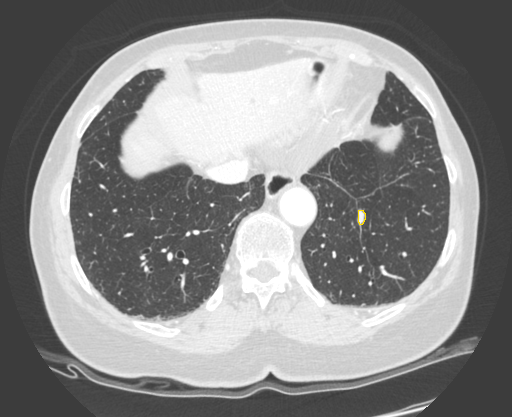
Thoracic CT, axial slice, lung window (level -600, width 1600 HU).
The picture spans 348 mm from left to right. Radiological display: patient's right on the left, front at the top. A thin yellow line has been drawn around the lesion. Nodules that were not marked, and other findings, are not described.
Solid nodule in the basal zone of the left lung, about 0.9 x 0.4 cm.